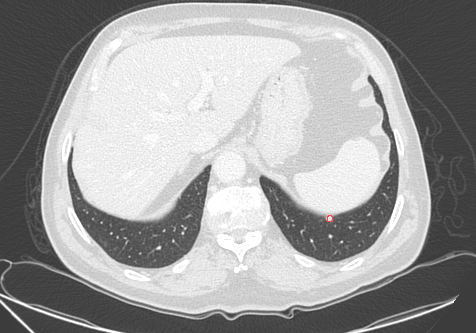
Chest CT, axial slice, lung window.
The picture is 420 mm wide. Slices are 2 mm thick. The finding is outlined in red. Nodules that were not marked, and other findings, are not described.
A lung nodule is seen in the left basal zone, posteriorly; it measures about 4 mm on this slice.